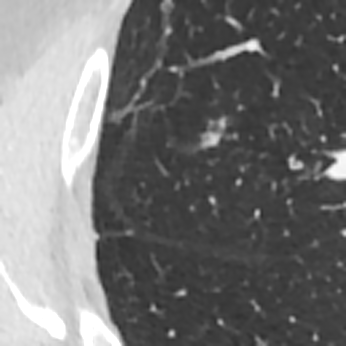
CT of the chest, enlarged transverse slice, lung window settings.
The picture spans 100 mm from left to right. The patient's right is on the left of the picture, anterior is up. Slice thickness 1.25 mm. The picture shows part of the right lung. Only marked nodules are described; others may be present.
- Findings: A nodule is seen in the right lung, away from the chest wall; it measures about 1.1 x 0.6 cm on this slice.